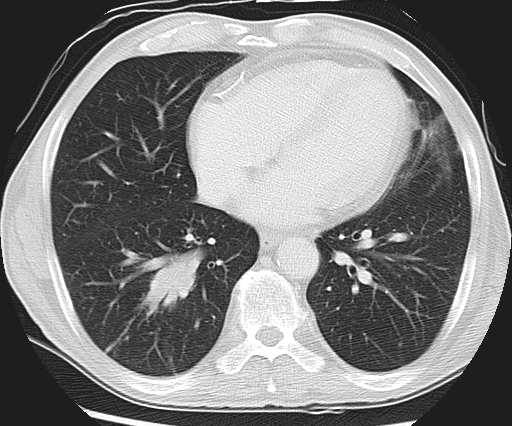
Thoracic CT, axial image, lung window (level -450, width 1500 HU).
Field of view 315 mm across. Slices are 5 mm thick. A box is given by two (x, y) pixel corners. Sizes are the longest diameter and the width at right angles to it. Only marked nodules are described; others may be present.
On this image: This slice shows a lesion of about 5.0 x 2.4 cm in the right lower lobe, posteriorly. Its bounding box is (144, 249)-(204, 310).